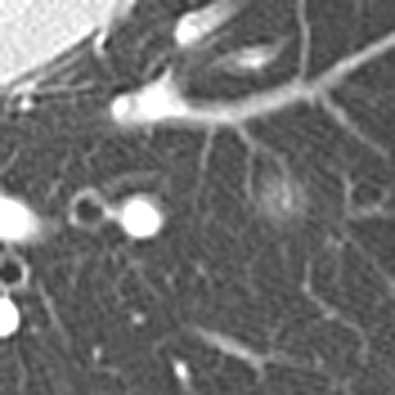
CT of the lungs, targeted axial slice, lung window.
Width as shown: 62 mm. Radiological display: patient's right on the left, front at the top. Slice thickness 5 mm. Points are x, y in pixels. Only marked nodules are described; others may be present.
On this image: This slice shows a solid nodule of about 0.8 x 0.7 cm in the lung. Location on the image: (288, 202).